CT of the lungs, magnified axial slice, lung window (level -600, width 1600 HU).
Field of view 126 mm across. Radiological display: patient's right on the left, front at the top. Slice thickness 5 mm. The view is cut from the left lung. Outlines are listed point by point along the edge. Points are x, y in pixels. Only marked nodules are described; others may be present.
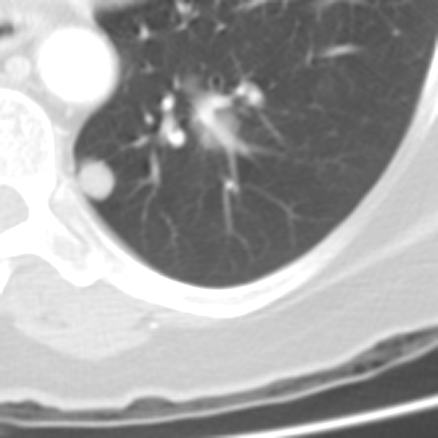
FINDINGS: There are two pulmonary nodules on this slice. (1) Nodule, 14 x 12 mm, in the left lung, outline 92,159 86,162 81,189 95,206 103,206 114,198 120,176 113,169 108,169 104,162. (2) 13 x 11 mm solid nodule in the left lung, outline 226,113 213,116 204,125 202,146 216,152 233,146 238,140 238,119.
IMPRESSION: Multiple pulmonary nodules, up to 14 mm here.